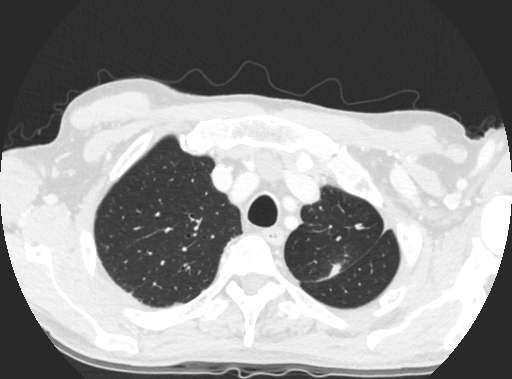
CT of the chest, contrast-enhanced, five axial slices from top to bottom, lung window (level -550, width 1400 HU).
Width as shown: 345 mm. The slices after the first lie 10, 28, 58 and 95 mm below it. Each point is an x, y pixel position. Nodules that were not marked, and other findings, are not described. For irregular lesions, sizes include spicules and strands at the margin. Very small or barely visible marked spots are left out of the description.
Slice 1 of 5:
There is a nodule in the left upper zone, measuring about 5 mm. It lies at (359, 227).
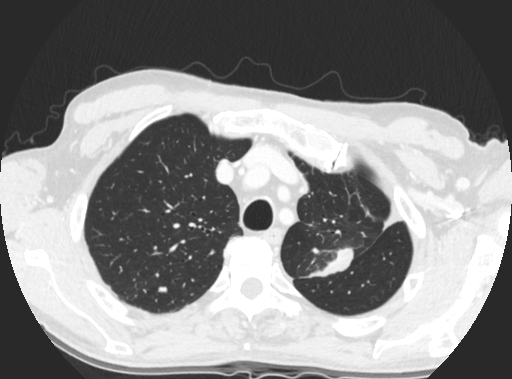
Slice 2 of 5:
At least two nodules are seen on this slice. (1) 4 x 2 mm nodule in the upper zone of the right lung, posteriorly, at (163, 289). (2) 30 x 13 mm irregular nodule or cluster of touching nodules in the left upper lobe, at (344, 258).
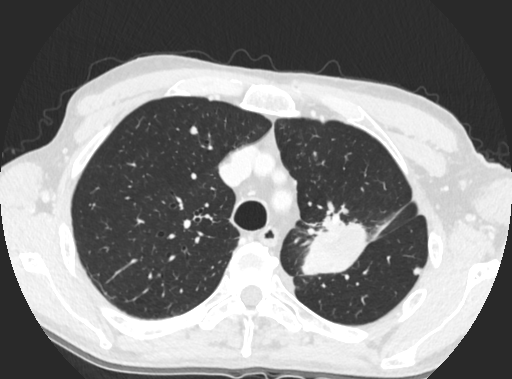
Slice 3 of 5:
There are three pulmonary lesions on this slice. (1) 4 mm nodule in the upper zone of the right lung, anterior, at (194, 129). (2) Solid mass, 50 x 34 mm, in the left upper lobe, at (334, 251). (3) 5 mm solid nodule in the upper zone of the left lung, posteriorly, at (418, 271).
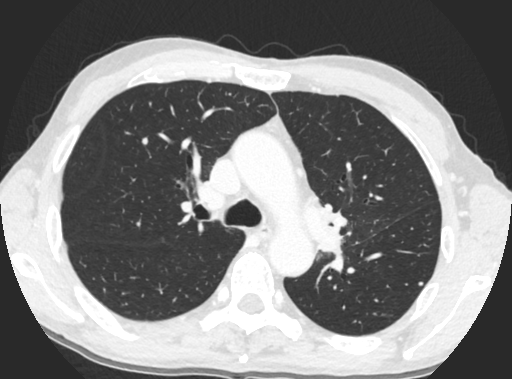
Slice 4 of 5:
This slice shows at least two lesions. (1) Nodule, 3 mm, in the upper zone of the right lung, anteriorly, away from the chest wall, at (145, 141). (2) Group of merging nodules or irregular mass, 32 x 12 mm, in the left upper lobe, at (328, 221).
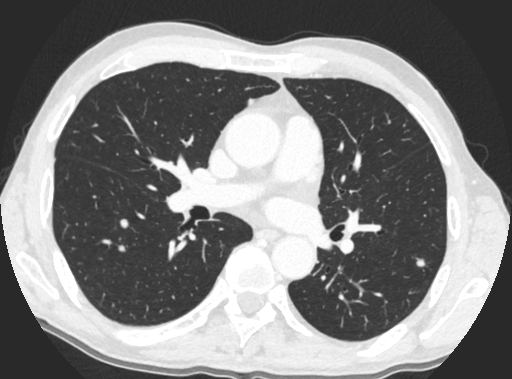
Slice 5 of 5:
There are two pulmonary nodules on this slice. (1) 6 mm nodule in the mid zone of the right lung, surrounded by aerated lung, at (124, 222). (2) Solid nodule, 7 mm, in the mid zone of the left lung, peripheral, at (421, 263).
Summary: Multiple pulmonary lesions in both lungs.